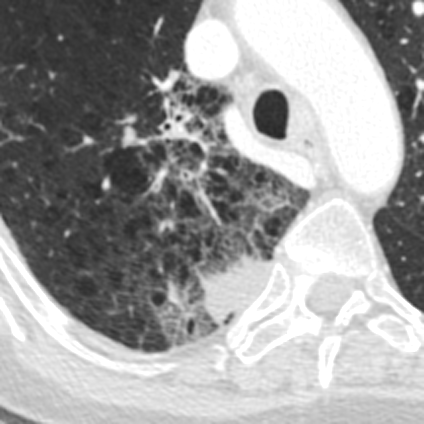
CT of the lungs, series of five magnified axial images, cranial to caudal, lung window settings.
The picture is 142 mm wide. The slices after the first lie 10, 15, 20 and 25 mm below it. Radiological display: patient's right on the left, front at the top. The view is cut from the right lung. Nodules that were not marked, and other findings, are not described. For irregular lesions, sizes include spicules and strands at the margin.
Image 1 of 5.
Solid mass in the right lung, about 2.5 x 1.7 cm. It is larger on the slices below.
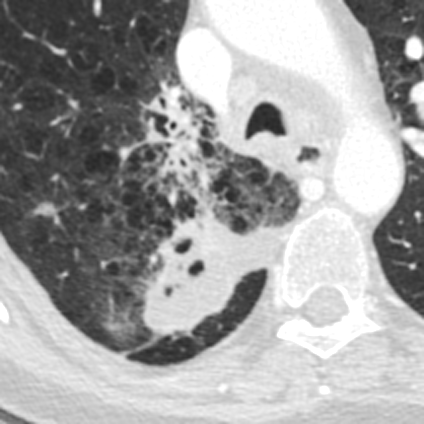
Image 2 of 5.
This slice shows a solid mass of about 5.4 x 3.2 cm in the right lung.
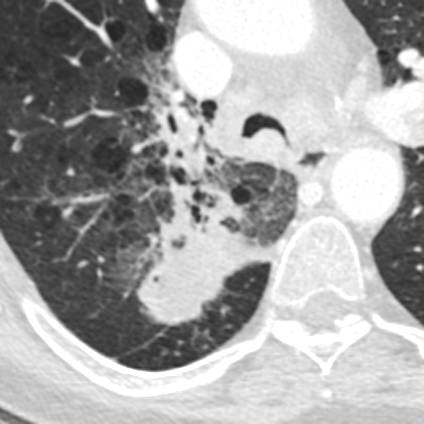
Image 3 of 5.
This slice shows a solid mass of about 4.9 x 4.4 cm in the right lung.
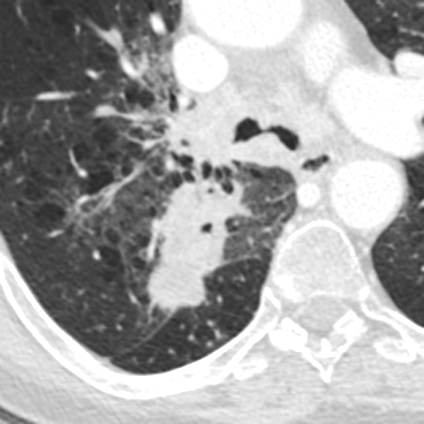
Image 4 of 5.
Solid mass in the right lung, about 4.9 x 2.8 cm.
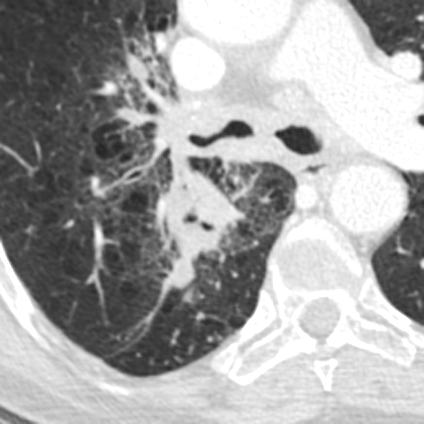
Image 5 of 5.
A solid mass is seen in the right lung; it measures about 4.4 x 2.9 cm on this slice. It is larger on the slices above.
Impression: Solid mass in the right lung, up to 5.4 cm on these images.